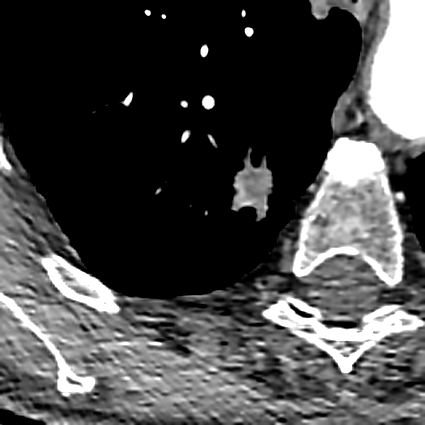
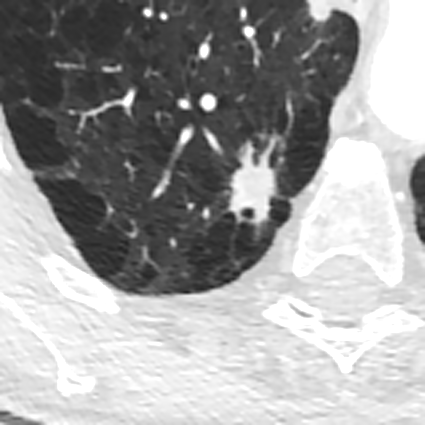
Thoracic CT, multiplanar views of a nodule.
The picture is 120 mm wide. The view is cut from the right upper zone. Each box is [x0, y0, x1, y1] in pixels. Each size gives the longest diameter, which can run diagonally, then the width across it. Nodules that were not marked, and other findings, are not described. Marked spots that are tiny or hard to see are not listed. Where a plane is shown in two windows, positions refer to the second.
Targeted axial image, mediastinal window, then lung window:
A solid nodule is seen in the right upper lung; it measures about 23 by 15 mm on this slice. It is of uniform soft-tissue density and hides the vessels within it. It is of soft-tissue attenuation, about 30 HU. Position: [230, 143, 277, 221].
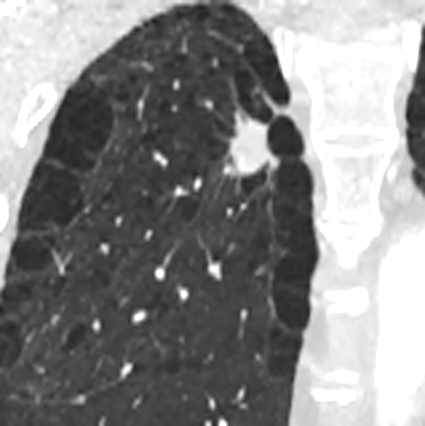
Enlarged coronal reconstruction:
This plane shows a solid nodule of about 16 by 15 mm in the right upper lung. Location on the image: [231, 120, 277, 172].
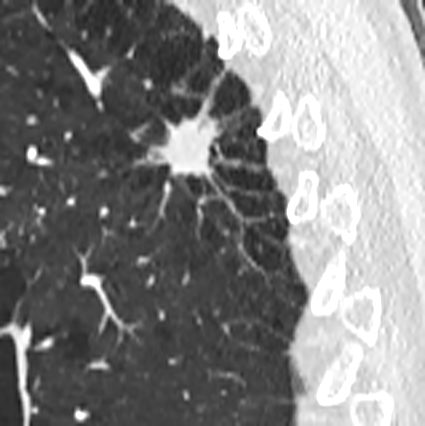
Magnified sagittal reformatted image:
This plane shows a solid nodule of about 22 by 17 mm in the right upper zone. Position: [151, 120, 222, 172].
Impression: Solid nodule in the right upper lung. It has a volume of about 1.9 mL and a craniocaudal extent of 15 mm.